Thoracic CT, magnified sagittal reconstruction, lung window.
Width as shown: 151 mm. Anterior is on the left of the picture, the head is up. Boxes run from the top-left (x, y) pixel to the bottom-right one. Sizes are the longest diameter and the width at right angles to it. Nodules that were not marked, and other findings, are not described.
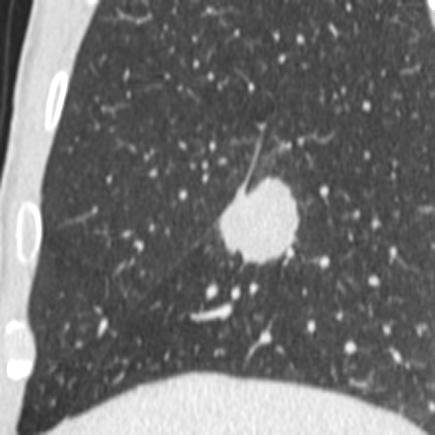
Description: There is a solid mass in the lung, measuring about 3.2 x 2.8 cm. Location on the image: (219, 181) to (300, 267).